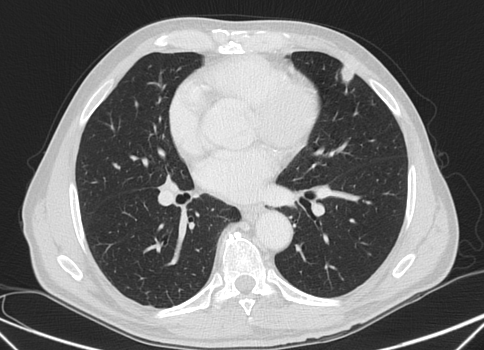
Chest CT with intravenous contrast, whole-chest slice followed by magnified views.
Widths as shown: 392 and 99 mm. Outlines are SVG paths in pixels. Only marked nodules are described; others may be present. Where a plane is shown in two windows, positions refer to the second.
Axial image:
There is an oval solid nodule in the left mid lung, anterior, abutting the pleura, measuring about 15 by 12 mm. Its edge follows M343 66L340 73L343 82L346 84L352 79L354 73Z.
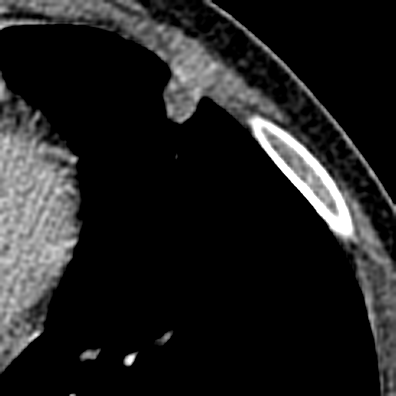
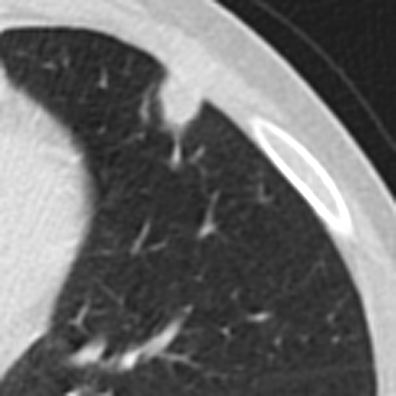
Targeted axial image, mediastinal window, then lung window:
Ovoid solid nodule in the lung, abutting the pleura, about 15 by 12 mm. Its edge follows M167 75L156 98L166 128L176 135L197 118L202 98Z.
Summary: Solid nodule in the left mid zone, up to 15 mm on these images.